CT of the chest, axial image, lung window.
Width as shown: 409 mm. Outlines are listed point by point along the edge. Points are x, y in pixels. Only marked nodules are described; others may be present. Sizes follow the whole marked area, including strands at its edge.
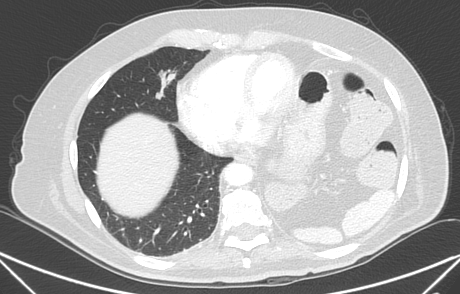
{"findings": "Cluster of touching nodules or irregular nodule in the right lower zone, anterior, about 30 by 17 mm.", "appearance": "It is of uniform soft-tissue density and hides the vessels within it.", "position": "Its outline runs through 176,73 170,74 167,78 166,77 167,72 162,71 160,73 161,90 159,92 157,92 156,99 160,100 163,97 165,97 164,89 175,78."}